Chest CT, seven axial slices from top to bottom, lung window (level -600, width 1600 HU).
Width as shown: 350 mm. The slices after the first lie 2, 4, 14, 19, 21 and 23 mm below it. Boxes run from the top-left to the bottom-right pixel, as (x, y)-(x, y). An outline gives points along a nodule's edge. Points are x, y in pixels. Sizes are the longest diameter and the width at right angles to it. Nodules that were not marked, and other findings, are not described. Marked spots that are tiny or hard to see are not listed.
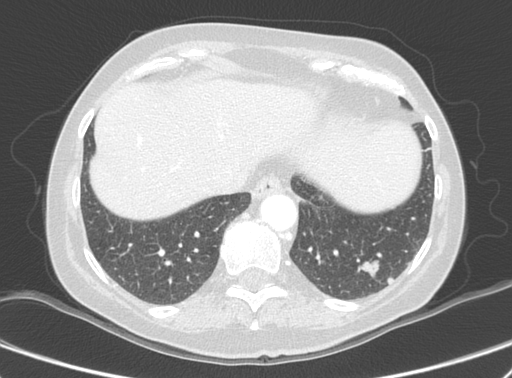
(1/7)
This slice shows at least two nodules. (1) Solid nodule, 16 x 13 mm, in the left lower lobe, posteriorly, close to the pleura, outline (379, 260) (375, 260) (372, 263) (365, 261) (360, 266) (359, 265) (358, 269) (368, 273) (372, 277) (375, 277) (380, 268). (2) Nodule, 6 mm, in the left lower zone, posteriorly, against the costal pleura, within (387, 278)-(394, 285).
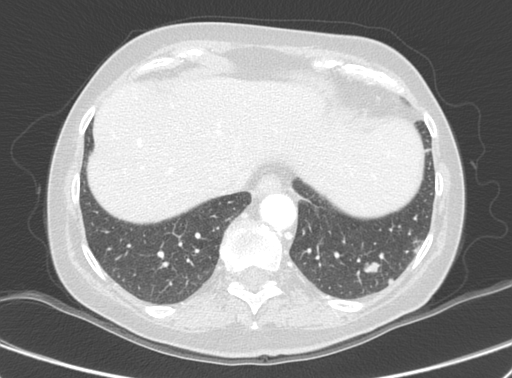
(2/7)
There are two pulmonary nodules on this slice. (1) Solid nodule, 11 x 8 mm, in the left lower lobe, posterior, outline (379, 264) (376, 262) (373, 262) (371, 264) (366, 263) (365, 270) (377, 271) (379, 268). (2) 6 x 4 mm nodule in the left lower lung, posteriorly, against the costal pleura, within (388, 278)-(394, 285).
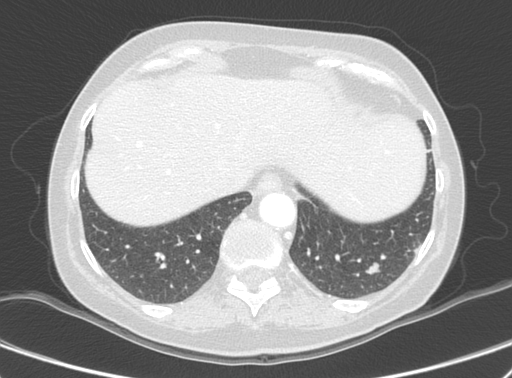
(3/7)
Solid nodule in the left lower lobe, posteriorly, about 11 x 8 mm. It is larger on the slices above. Position: (366, 263)-(379, 274).
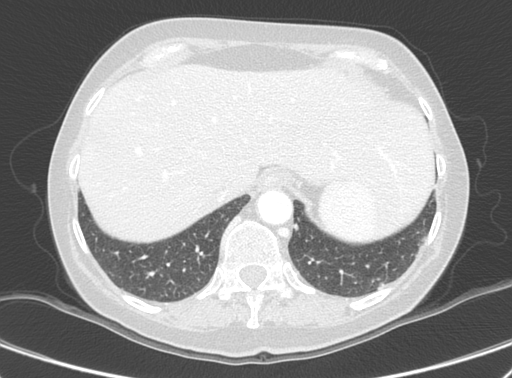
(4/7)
There is a nodule in the lower zone of the left lung, measuring about 5 x 3 mm. Location on the image: (296, 226).
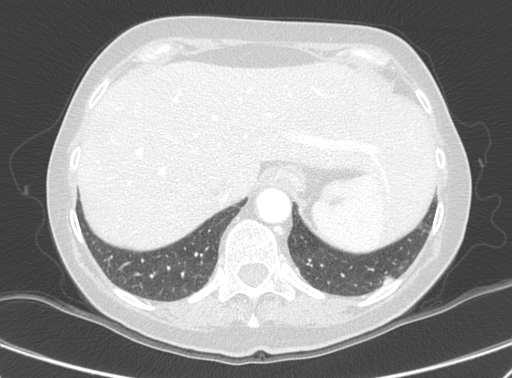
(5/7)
This slice shows a nodule of about 12 x 6 mm in the left lower lung, posterior, against the costal pleura. Outline: (396, 278) (388, 276) (382, 287) (389, 285).
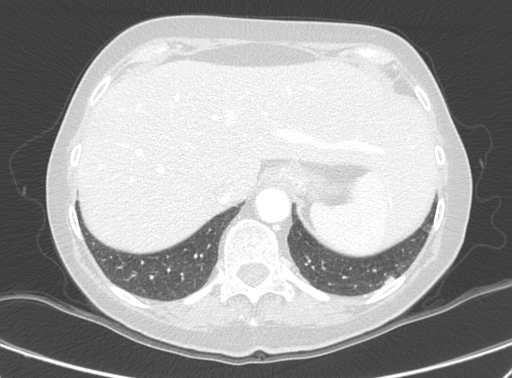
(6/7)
There is a nodule in the lower zone of the left lung, posterior, measuring about 9 x 3 mm. Its bounding box is (384, 277)-(394, 285).
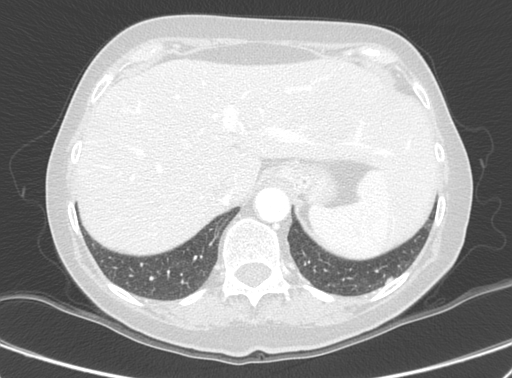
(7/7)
This slice shows a nodule of about 7 x 3 mm in the left lower zone, posterior. Location on the image: (385, 277)-(394, 284).
Conclusion: These slices show multiple nodules in the left lung.